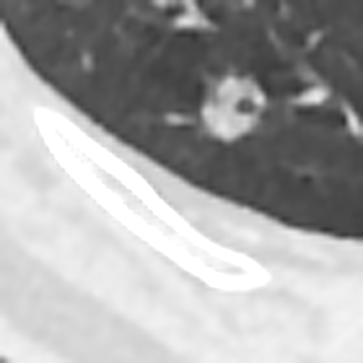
Chest CT, enlarged transverse slice, lung window (level -600, width 1500 HU).
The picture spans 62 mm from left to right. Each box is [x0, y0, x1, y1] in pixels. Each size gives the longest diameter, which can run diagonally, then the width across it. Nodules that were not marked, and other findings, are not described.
Findings: There is a nodule in the lung, subpleural, measuring about 10 x 9 mm. Location on the image: [207, 83, 258, 139].